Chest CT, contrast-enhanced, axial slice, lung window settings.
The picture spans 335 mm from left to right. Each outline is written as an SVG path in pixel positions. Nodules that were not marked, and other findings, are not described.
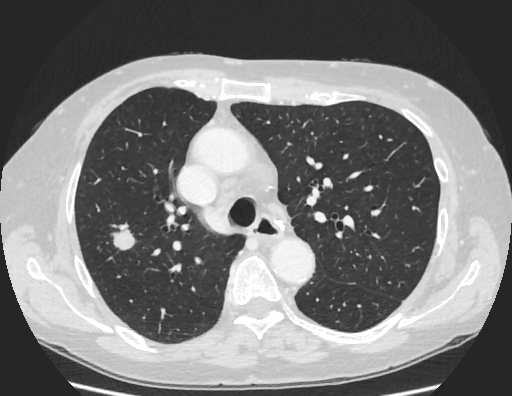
On this image: Solid pulmonary nodule in the right lung, about 16 x 15 mm. Its outline runs through M128 229L112 234L114 245L121 250L129 249L135 242L132 233Z.